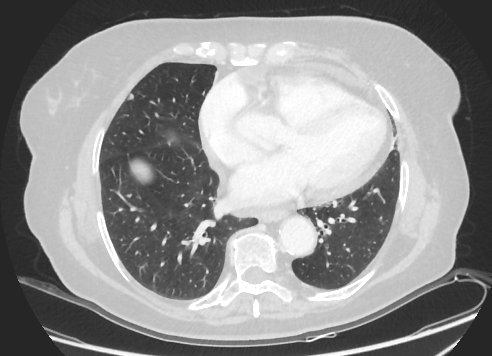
Chest CT, axial image, lung window (level -500, width 1500 HU).
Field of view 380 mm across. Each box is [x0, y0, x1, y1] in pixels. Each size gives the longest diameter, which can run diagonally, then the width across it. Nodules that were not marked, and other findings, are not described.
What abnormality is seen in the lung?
An oval nodule is seen in the right lower lung, anterior, against the costal pleura; it measures about 7 x 5 mm on this slice.
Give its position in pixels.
It lies within [126, 93, 133, 100].